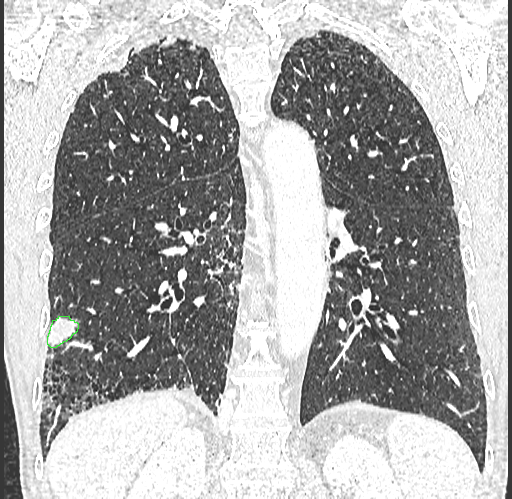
Thoracic CT, contrast-enhanced, coronal reformat, lung window (level -600, width 1500 HU).
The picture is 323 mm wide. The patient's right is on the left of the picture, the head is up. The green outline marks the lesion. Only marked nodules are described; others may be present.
On this image: There is a solid nodule in the right lower zone, measuring about 22 x 14 mm. It is dense throughout, with no ground-glass part.
Conclusion: 22 mm solid nodule in the right lower zone.